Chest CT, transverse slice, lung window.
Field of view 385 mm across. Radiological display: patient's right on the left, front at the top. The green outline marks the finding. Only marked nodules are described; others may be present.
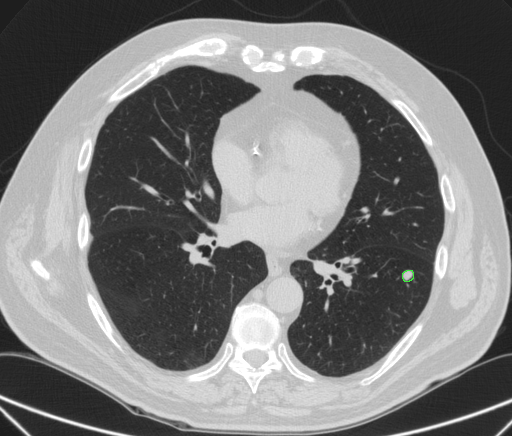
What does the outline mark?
This slice shows a solid nodule of about 0.8 x 0.7 cm in the left lung.